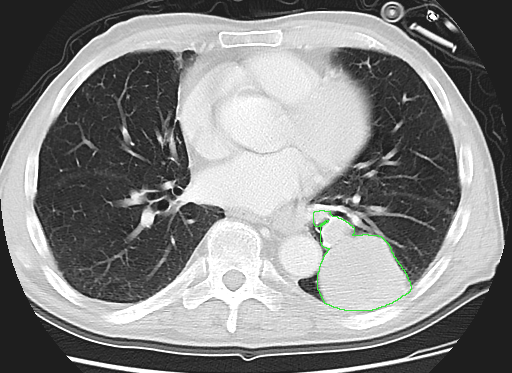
CT of the lungs, axial image, lung window (level -450, width 1500 HU).
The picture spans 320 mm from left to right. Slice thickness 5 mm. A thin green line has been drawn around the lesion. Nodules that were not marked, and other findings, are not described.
- Findings: A solid mass is seen in the left lower zone, posteriorly; it measures about 7.7 x 5.4 cm on this slice.
- Appearance: It is of uniform soft-tissue density and hides the vessels within it.